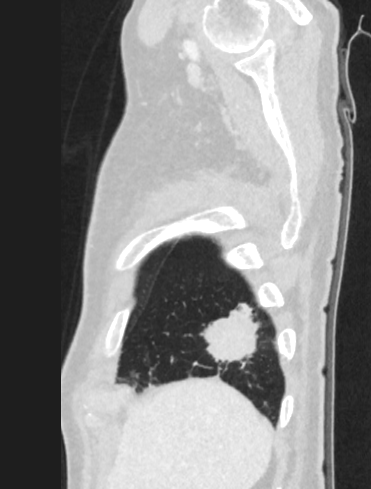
Thoracic CT, contrast-enhanced, sagittal reformat, lung window.
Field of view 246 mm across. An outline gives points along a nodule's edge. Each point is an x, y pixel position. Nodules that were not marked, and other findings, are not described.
On this image: This plane shows a solid mass of about 39 by 31 mm in the lower lung. It is of uniform soft-tissue density and hides the vessels within it. Its outline runs through 248,309 231,311 228,318 218,320 207,331 209,352 223,360 233,360 255,348 254,337 258,328 250,322 249,317 253,313.
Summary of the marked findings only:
Lower lung: solid mass, 39 mm.